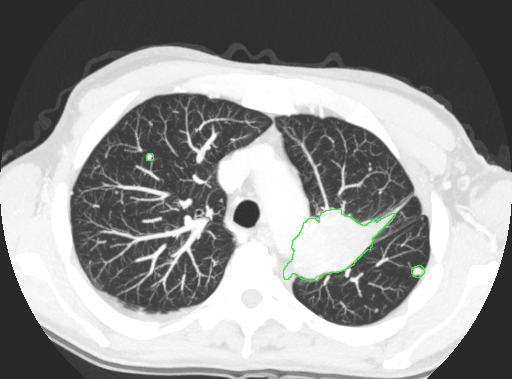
Chest CT with intravenous contrast, 11 mm axial MIP, lung window settings.
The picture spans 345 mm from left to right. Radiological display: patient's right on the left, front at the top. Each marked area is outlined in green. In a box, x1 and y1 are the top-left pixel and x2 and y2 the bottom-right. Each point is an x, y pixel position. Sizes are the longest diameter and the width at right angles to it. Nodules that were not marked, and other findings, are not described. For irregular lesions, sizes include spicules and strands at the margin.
- Findings: This projection shows at least three lesions. (1) Nodule, 0.4 x 0.4 cm, in the upper zone of the right lung, at (150, 156). (2) Group of merging nodules or irregular mass, 8.6 x 4.1 cm, in the left upper lobe, within x1=284 y1=210 x2=394 y2=279. (3) Solid nodule, 0.8 x 0.7 cm, in the left upper lung, posterior, within x1=412 y1=266 x2=423 y2=276.
- Impression: Multiple pulmonary lesions in both lungs, up to 8.6 cm here.